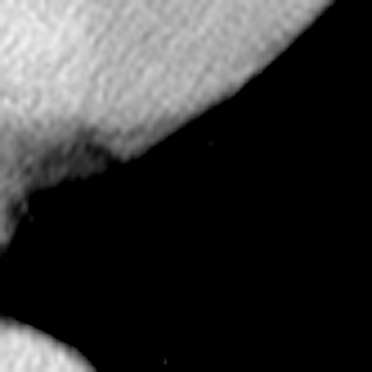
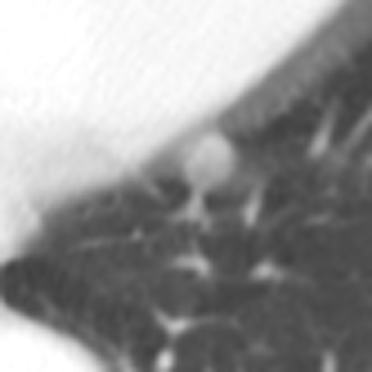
Thoracic CT, enlarged axial slice, shown in a soft-tissue window and a lung window.
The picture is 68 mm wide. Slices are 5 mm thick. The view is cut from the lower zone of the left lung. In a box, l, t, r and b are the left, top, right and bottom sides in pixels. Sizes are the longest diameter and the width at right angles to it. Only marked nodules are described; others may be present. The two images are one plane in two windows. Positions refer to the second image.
Findings: Rounded lung nodule in the left lower lung, about 12 by 10 mm. It lies within l=184, t=134, r=237, b=196.
Impression: 12 mm lung nodule in the left lower zone.